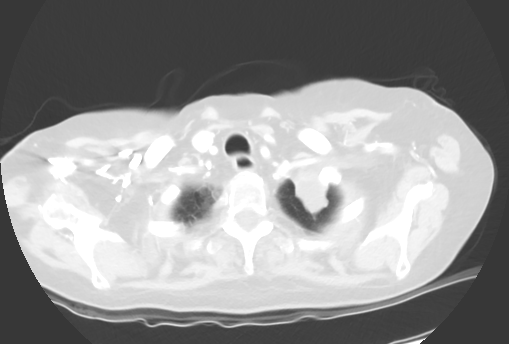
Thoracic CT, axial slice, lung window.
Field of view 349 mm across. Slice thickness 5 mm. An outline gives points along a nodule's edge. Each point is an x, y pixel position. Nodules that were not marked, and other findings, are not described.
{"findings": "Solid mass in the left lung, about 32 by 21 mm.", "position": "Its edge follows 298,170 293,176 296,185 297,195 302,198 310,212 315,212 326,206 324,193 327,187 319,180 318,174 311,169 305,171."}